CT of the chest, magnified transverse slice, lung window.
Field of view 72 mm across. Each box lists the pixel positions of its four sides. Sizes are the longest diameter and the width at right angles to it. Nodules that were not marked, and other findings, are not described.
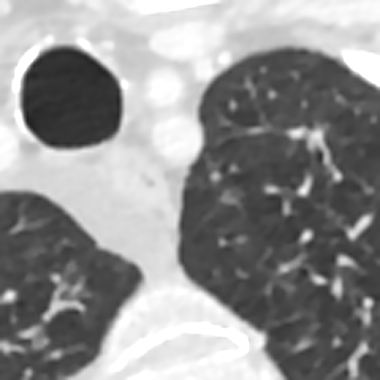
FINDINGS: There is a pulmonary nodule, measuring about 0.3 x 0.2 cm. Position: left=223, top=190, right=236, bottom=205.